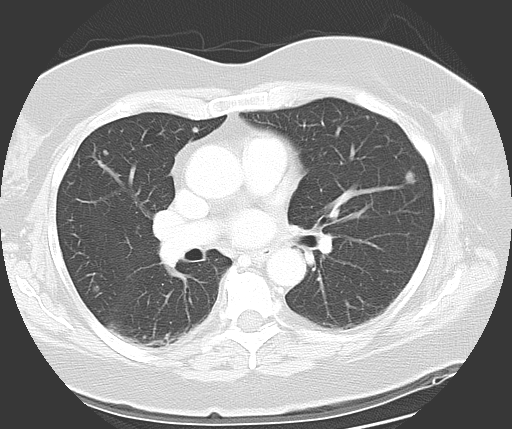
CT of the lungs, axial slice, lung window (level -600, width 1500 HU).
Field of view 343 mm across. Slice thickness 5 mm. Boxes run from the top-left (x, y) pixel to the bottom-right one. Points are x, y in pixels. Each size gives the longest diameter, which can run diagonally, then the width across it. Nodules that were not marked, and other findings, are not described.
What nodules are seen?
There are four pulmonary nodules on this slice. (1) 6 mm nodule in the right mid lung, posteriorly, close to the pleura, within (93, 284) to (99, 291). (2) Nodule, 5 mm, in the right mid zone, anteriorly, at (106, 153). (3) Nodule, 4 mm, in the mid zone of the right lung, anteriorly, peripheral, at (195, 129). (4) Nodule, 11 by 8 mm, in the left mid zone, subpleural, within (405, 170) to (416, 185).